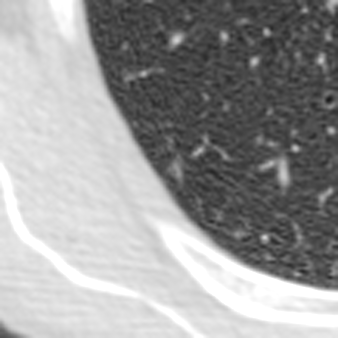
Thoracic CT, transverse slice, magnified, lung window (level -500, width 1500 HU).
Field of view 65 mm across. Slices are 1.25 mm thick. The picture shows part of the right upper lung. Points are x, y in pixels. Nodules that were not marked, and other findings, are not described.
This slice shows a lung nodule of about 5 mm in the right upper lung, against the costal pleura. Location on the image: (177, 170).